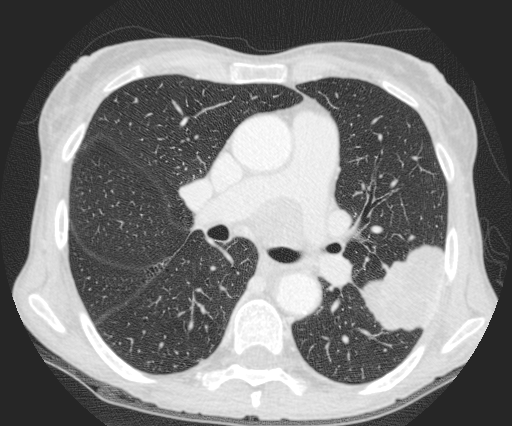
Chest CT, contrast-enhanced, axial image, lung window (level -500, width 1500 HU).
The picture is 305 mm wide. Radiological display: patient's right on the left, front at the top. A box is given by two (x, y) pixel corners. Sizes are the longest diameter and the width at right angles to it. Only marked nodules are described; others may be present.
This slice shows a solid lung mass of about 60 by 45 mm in the left mid lung, in contact with the chest wall pleura. It is of uniform soft-tissue density and hides the vessels within it. Location on the image: (361, 244)-(446, 332).